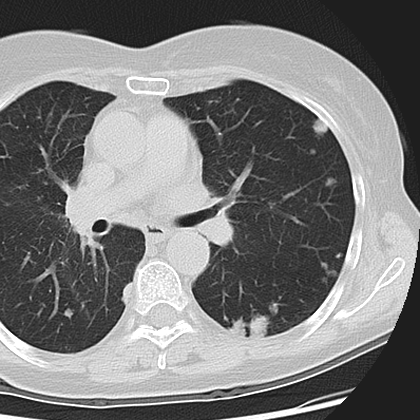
Thoracic CT, series of five magnified axial images, cranial to caudal, lung window settings.
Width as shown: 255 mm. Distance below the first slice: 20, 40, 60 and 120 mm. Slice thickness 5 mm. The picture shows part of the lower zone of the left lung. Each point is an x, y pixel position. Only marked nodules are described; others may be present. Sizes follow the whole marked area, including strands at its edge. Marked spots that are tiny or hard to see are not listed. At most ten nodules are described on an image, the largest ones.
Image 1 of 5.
There are seven pulmonary nodules on this slice. (1) Lung nodule, 6 mm, surrounded by aerated lung, at (69, 313). (2) 13 by 4 mm lung nodule, at (127, 289). (3) 14 by 14 mm solid lung nodule in the left lower lung, at (259, 325). (4) Lung nodule, 4 mm, in the left lung, at (313, 152). (5) Lung nodule, 10 by 8 mm, in the left lung, against the costal pleura, at (318, 126). (6) 8 by 6 mm lung nodule in the left lung, close to the pleura, at (331, 182). (7) Lung nodule, 6 by 3 mm, in the left lung, abutting the pleura, at (341, 255).
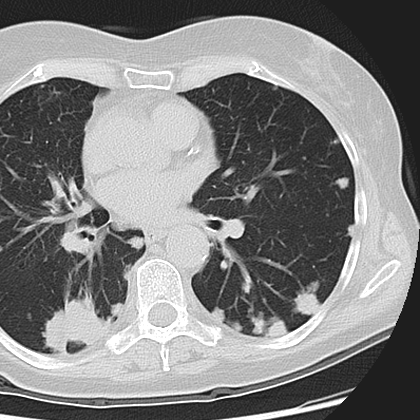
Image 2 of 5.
At least nine lesions are seen on this slice. (1) 54 by 30 mm group of merging nodules or irregular mass, at (79, 320). (2) 6 by 3 mm lung nodule, at (127, 273). (3) 10 by 8 mm lung nodule, at (137, 242). (4) Solid lung nodule, 24 by 16 mm, in the left lower lung, at (275, 327). (5) 4 by 2 mm lung nodule in the left lung, at (274, 88). (6) 22 by 17 mm solid lung nodule in the left lower zone, at (307, 304). (7) Lung nodule, 5 mm, in the left lung, at (336, 141). (8) 10 by 9 mm lung nodule in the left lung, peripheral, at (343, 182). (9) 8 by 4 mm lung nodule in the left lung, in contact with the chest wall pleura, at (351, 228).
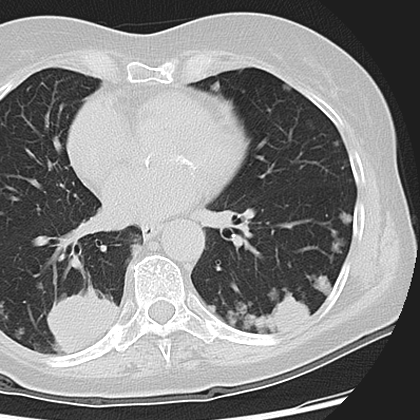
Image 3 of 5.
This slice shows at least 11 lesions. (1) Lung nodule, 7 by 4 mm, peripheral, at (21, 333). (2) Solid mass, 46 by 37 mm, at (79, 320). (3) Lung nodule, 8 by 5 mm, at (134, 248). (4) 5 by 3 mm lung nodule in the left lung, at (212, 308). (5) Lung nodule, 6 mm, in the left lung, subpleural, at (216, 87). (6) 51 by 28 mm group of merging nodules or irregular mass in the left lower lung, at (289, 314). (7) Lung nodule, 5 mm, in the left lung, against the costal pleura, at (287, 88). (8) Lung nodule, 16 by 11 mm, in the left lung, at (321, 283). (9) 15 by 10 mm lung nodule in the left lung, at (338, 243). (10) Lung nodule, 10 by 7 mm, in the left lung, in contact with the chest wall pleura, at (347, 219).
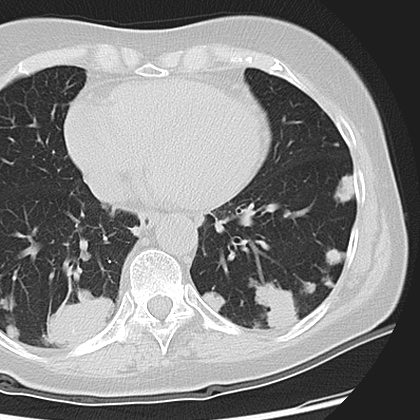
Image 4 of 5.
This slice shows at least five lesions. (1) Solid mass, 44 by 30 mm, at (76, 322). (2) 14 by 12 mm lung nodule in the left lung, at (214, 299). (3) Irregular mass or group of merging nodules, 40 by 26 mm, in the lower zone of the left lung, at (283, 313). (4) Solid lung nodule, 12 by 11 mm, in the left lower lung, at (335, 257). (5) Lung nodule, 19 by 11 mm, in the left lung, against the costal pleura, at (345, 193).
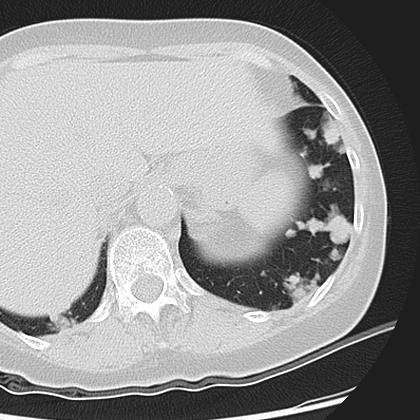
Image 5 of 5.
At least nine lesions are seen on this slice. (1) Solid lung nodule, 19 by 11 mm, at (62, 321). (2) Lung nodule, 5 mm, in the left lung, surrounded by aerated lung, at (263, 273). (3) Lung nodule, 6 mm, in the left lung, at (290, 233). (4) Cluster of touching nodules or irregular nodule, 25 by 19 mm, in the left lower lung, at (298, 287). (5) 8 by 5 mm cluster of touching nodules or irregular nodule in the left lung, at (306, 153). (6) Lung nodule, 10 by 8 mm, in the left lung, at (312, 134). (7) 11 by 10 mm solid lung nodule in the left lung, at (315, 171). (8) 33 by 26 mm group of merging nodules or irregular mass in the lower zone of the left lung, at (336, 225). (9) Solid lung nodule, 29 by 11 mm, in the left lung, abutting the pleura, at (331, 136).
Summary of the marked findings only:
These slices show multiple lesions in both lungs.